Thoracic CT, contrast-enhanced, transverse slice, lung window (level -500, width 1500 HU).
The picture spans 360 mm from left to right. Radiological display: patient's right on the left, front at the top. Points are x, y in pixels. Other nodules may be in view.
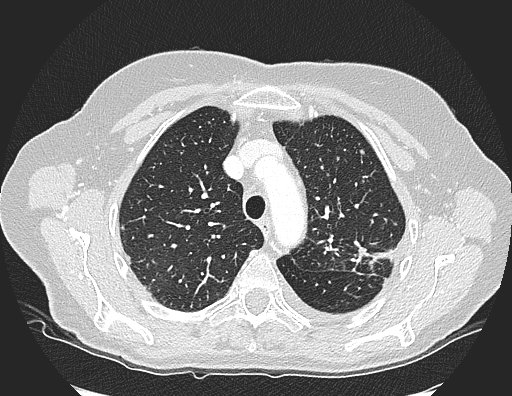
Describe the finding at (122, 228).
Nodule in the right upper lung, against the costal pleura, about 0.3 x 0.3 cm.